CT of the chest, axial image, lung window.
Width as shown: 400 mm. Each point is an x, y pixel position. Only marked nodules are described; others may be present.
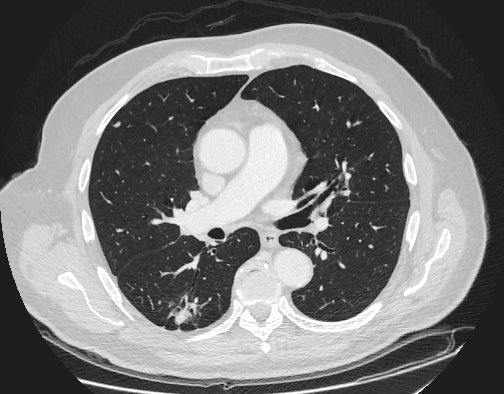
- Findings: This slice shows a solid lung nodule of about 1.6 x 1.1 cm in the right mid zone, posteriorly.
- Position: (181, 317).